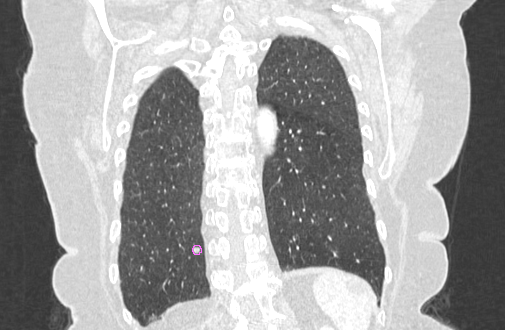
CT of the lungs with intravenous contrast, coronal reformat, lung window settings.
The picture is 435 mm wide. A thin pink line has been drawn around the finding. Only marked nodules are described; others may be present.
A nodule is seen in the right lower zone; it measures about 7 mm on this plane.